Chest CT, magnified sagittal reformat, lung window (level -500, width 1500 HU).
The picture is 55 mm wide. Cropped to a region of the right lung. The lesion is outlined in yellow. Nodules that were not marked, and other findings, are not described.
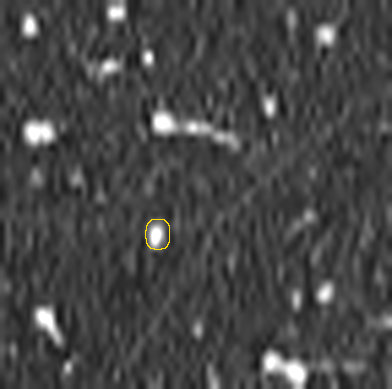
- Findings: There is a nodule in the right lung, measuring about 4 mm.
- Impression: 4 mm nodule in the right lung.